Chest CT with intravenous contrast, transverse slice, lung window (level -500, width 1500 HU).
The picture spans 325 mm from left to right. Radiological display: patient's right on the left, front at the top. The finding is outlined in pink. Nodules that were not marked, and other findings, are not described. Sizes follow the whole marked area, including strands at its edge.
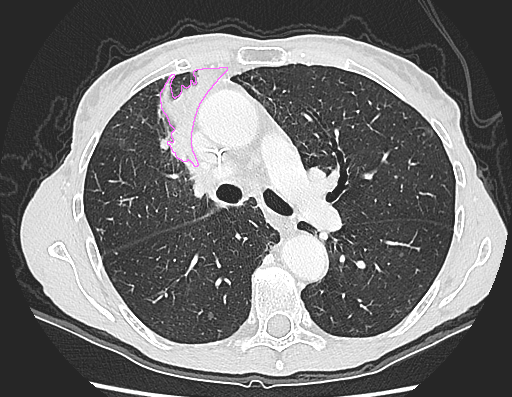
FINDINGS: A solid mass is seen in the right lung, anteriorly; it measures about 6.5 x 3.6 cm on this slice.